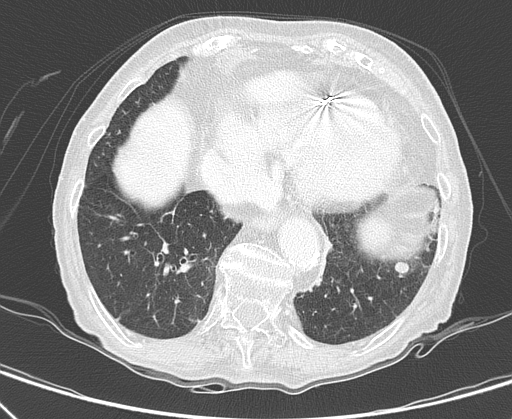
CT of the lungs, contrast-enhanced, transverse slice, lung window settings.
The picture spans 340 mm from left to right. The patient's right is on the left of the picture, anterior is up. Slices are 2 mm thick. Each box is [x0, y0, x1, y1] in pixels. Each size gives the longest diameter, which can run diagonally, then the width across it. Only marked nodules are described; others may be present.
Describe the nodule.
Solid lung nodule in the basal zone of the left lung, about 10 by 8 mm.
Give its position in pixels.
Position: [395, 263, 409, 274].